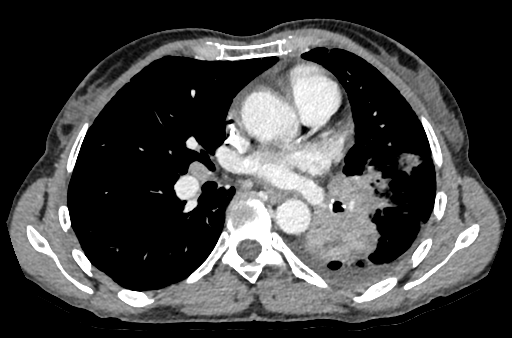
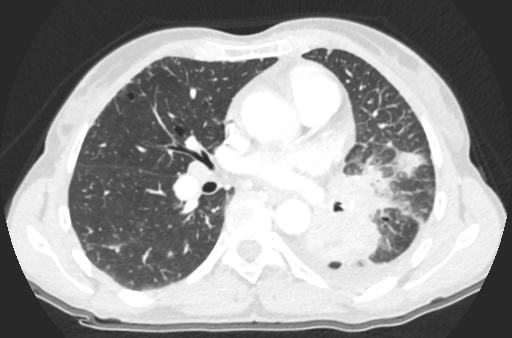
CT of the lungs, axial image, mediastinal window, then lung window.
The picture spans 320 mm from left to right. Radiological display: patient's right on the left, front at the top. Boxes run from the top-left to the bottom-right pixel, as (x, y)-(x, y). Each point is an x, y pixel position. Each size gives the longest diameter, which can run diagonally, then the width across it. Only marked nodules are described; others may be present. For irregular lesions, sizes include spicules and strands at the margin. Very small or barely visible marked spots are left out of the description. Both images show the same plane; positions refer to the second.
On this image: This slice shows at least two lesions. (1) 0.4 x 0.3 cm nodule in the mid zone of the right lung, posteriorly, surrounded by aerated lung, at (171, 254). (2) 7.9 x 7.3 cm group of merging nodules or irregular mass in the left lung, posterior, within (307, 165)-(429, 287).
IMPRESSION: Multiple pulmonary lesions in both lungs, up to 7.9 cm here.